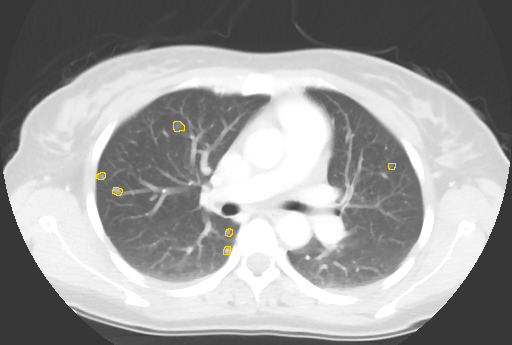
Chest CT, contrast-enhanced, axial image, lung window.
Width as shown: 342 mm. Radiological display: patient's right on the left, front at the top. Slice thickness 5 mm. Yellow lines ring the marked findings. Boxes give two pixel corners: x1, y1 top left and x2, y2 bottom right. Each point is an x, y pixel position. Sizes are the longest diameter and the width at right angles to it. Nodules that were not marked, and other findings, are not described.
{"findings": "This slice shows six pulmonary nodules. (1) 5 mm lung nodule in the right mid zone, within x1=97 y1=173 x2=104 y2=178. (2) Lung nodule, 5 mm, in the right mid lung, within x1=113 y1=188 x2=121 y2=194. (3) Lung nodule, 7 mm, in the right lung, anterior, within x1=174 y1=122 x2=183 y2=130. (4) Lung nodule, 5 mm, in the mid zone of the right lung, posteriorly, abutting the mediastinal or hilar structures, at (227, 250). (5) 4 mm lung nodule in the mid zone of the right lung, posterior, at (229, 232). (6) 4 mm lung nodule in the left mid zone, close to the pleura, at (391, 166).", "impression": "Six pulmonary nodules in both lungs, the largest 7 mm on this slice."}